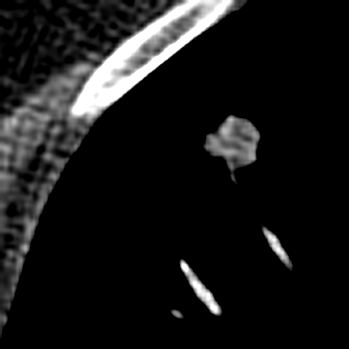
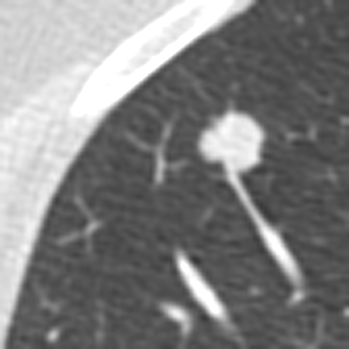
CT of the lungs, targeted axial slice, shown in a soft-tissue window and a lung window.
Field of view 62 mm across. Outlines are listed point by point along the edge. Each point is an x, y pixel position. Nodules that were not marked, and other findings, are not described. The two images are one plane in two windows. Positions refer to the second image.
Description: Solid nodule in the lung, about 12 x 11 mm. Its edge follows 245,112 217,121 199,142 208,160 237,178 260,164 265,146 264,130.
Summary: 12 mm solid nodule in the lung.